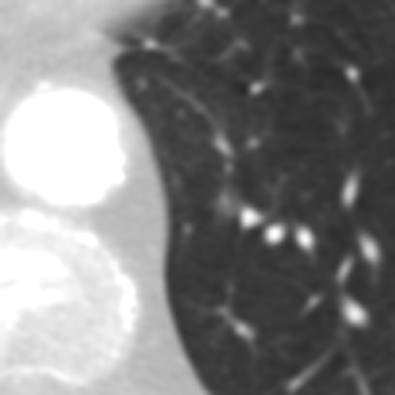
CT of the chest, enlarged axial slice, lung window settings.
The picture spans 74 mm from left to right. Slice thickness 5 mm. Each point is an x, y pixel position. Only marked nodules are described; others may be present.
Description: Lesion in the lung, about 6 mm. Location on the image: (229, 205).